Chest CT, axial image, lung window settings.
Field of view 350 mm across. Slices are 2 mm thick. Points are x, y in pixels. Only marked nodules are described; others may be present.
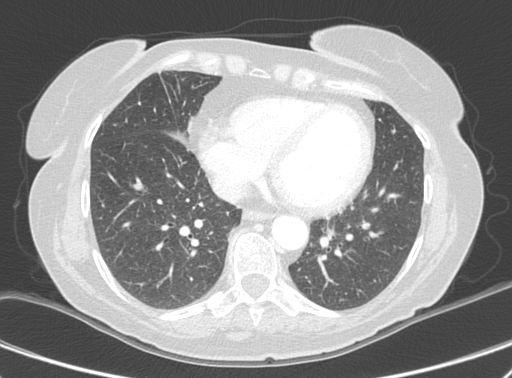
Lung nodule in the left lower zone, about 0.7 x 0.6 cm. Location on the image: (330, 233).